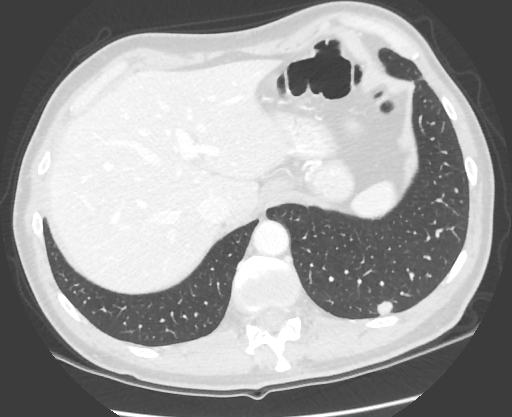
Chest CT with intravenous contrast, transverse slice, lung window settings.
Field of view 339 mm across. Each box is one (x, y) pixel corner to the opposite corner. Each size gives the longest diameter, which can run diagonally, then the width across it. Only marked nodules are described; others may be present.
A round nodule is seen in the left lower lung, posterior, against the costal pleura; it measures about 11 x 10 mm on this slice. Position: (378, 301) to (392, 315).